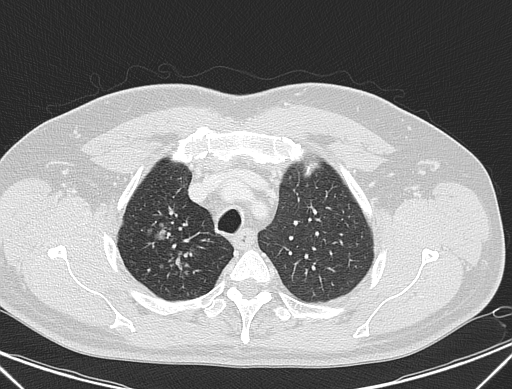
Chest CT, contrast-enhanced, transverse slice at the level of the upper lung zones, lung window (level -500, width 1500 HU).
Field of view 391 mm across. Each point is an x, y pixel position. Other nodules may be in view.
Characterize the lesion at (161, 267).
Lung nodule in the upper zone of the right lung, posterior, surrounded by aerated lung, about 3 mm.
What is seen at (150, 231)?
Lung nodule in the upper zone of the right lung, surrounded by aerated lung, about 6 x 3 mm.
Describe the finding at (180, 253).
Subsolid lesion in the right upper lobe, about 4 mm.